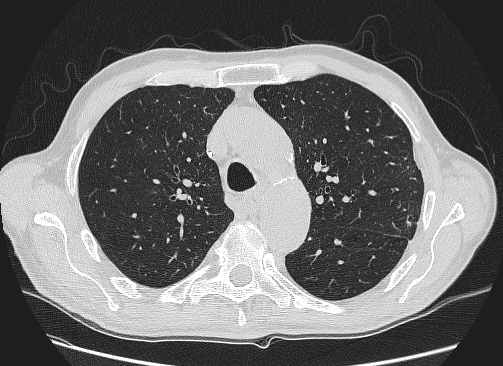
Chest CT, series of six axial images, cranial to caudal, lung window (level -450, width 1500 HU).
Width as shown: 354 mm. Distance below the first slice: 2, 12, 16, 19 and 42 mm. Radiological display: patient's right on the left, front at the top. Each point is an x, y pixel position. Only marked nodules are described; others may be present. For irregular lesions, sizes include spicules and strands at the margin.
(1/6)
A pulmonary nodule is seen in the left upper zone; it measures about 0.4 x 0.2 cm on this slice. Position: (409, 223).
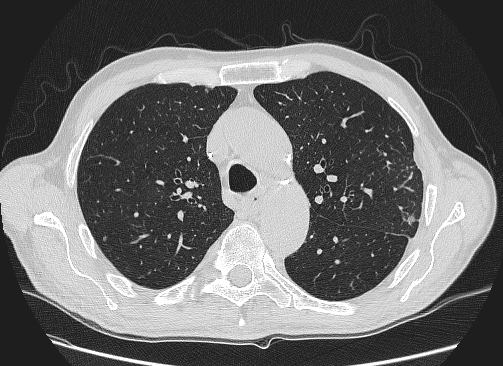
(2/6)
Pulmonary nodule in the upper zone of the left lung, close to the pleura, about 0.7 x 0.6 cm. Distance to the pleura is about 2 mm. Location on the image: (412, 218).
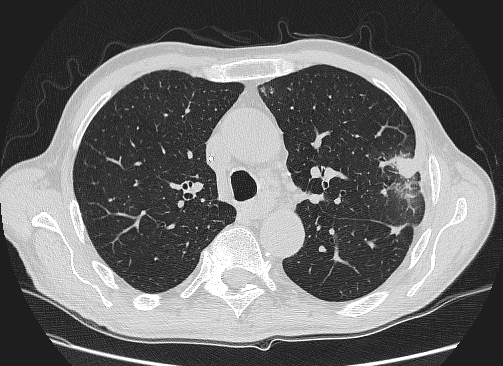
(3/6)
This slice shows at least two lesions. (1) 0.4 x 0.4 cm solid pulmonary nodule, anterior, at (262, 89). (2) Irregular mass or group of merging nodules, 3.4 x 3.0 cm, in the left lung, at (405, 167).
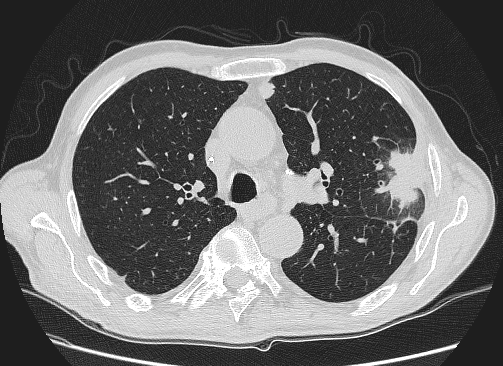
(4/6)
This slice shows two pulmonary lesions. (1) 1.2 x 0.9 cm solid pulmonary nodule, anteriorly, at (268, 90). (2) 4.4 x 2.7 cm solid lung mass in the left lung, at (404, 186).
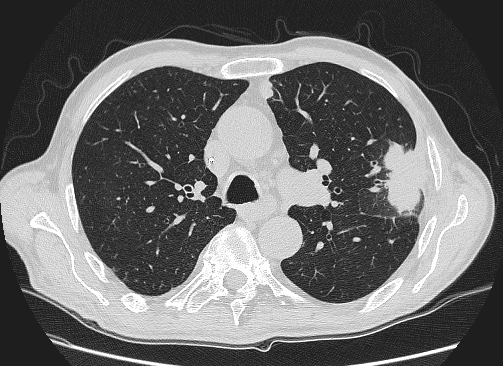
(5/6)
There are two pulmonary lesions on this slice. (1) Solid pulmonary nodule, 1.4 x 1.1 cm, anteriorly, at (266, 90). (2) Solid lung mass, 5.2 x 3.1 cm, in the left lung, in contact with the chest wall pleura, at (406, 177).
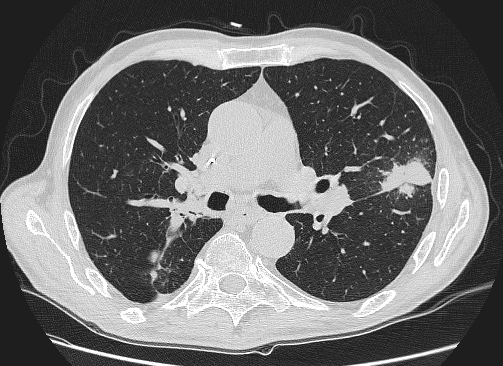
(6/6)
This slice shows at least two lesions. (1) 2.4 x 1.3 cm cluster of touching nodules or irregular nodule in the right mid zone, posteriorly, at (176, 220). (2) Irregular mass or group of merging nodules, 3.6 x 2.8 cm, in the left lung, at (405, 177).
Impression: Multiple pulmonary lesions in both lungs.